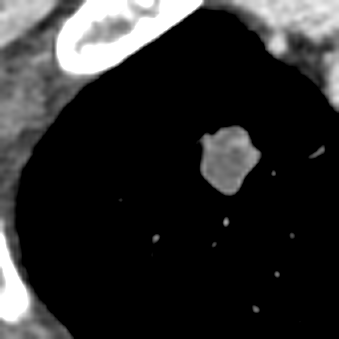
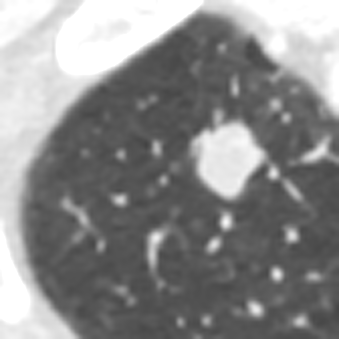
CT of the lungs, targeted axial image, mediastinal window, then lung window.
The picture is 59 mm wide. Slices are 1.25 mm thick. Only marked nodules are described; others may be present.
On this image: A solid nodule is seen in the lung, surrounded by aerated lung; it measures about 1.3 x 1.2 cm on this slice. It is dense throughout, with no ground-glass part. On the soft-tissue window it remains visible, about 20 HU.
IMPRESSION: Solid nodule in the lung, 1.3 cm.